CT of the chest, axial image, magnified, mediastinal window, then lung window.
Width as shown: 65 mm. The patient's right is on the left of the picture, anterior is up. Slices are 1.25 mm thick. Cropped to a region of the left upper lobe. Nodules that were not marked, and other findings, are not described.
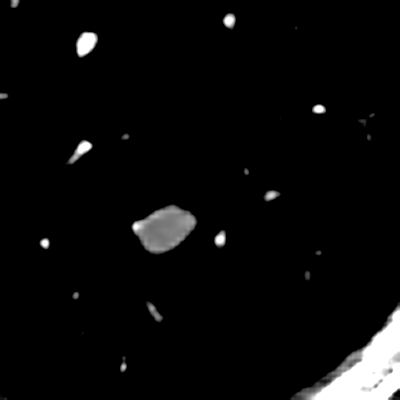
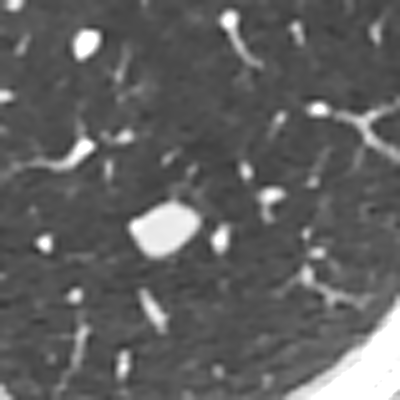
There is a solid nodule in the left upper lobe, away from the chest wall, measuring about 11 by 8 mm.